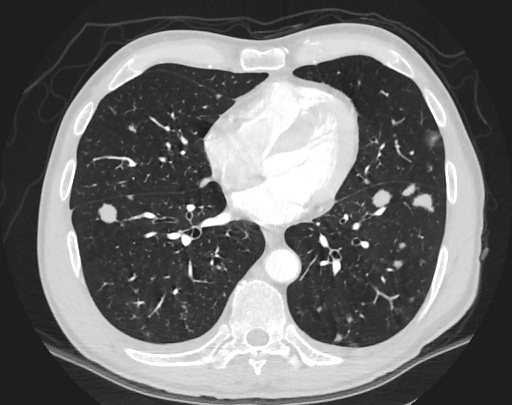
Thoracic CT, axial image, lung window.
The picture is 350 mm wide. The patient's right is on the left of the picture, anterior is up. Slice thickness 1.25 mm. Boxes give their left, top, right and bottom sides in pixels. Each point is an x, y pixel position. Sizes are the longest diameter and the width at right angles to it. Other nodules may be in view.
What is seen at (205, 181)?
Nodule in the right lower zone, about 10 by 6 mm.
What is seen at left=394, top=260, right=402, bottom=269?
Nodule in the lower zone of the left lung, surrounded by aerated lung, about 7 mm.
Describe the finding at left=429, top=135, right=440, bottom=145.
Nodule in the left lower lung, anterior, about 9 by 7 mm.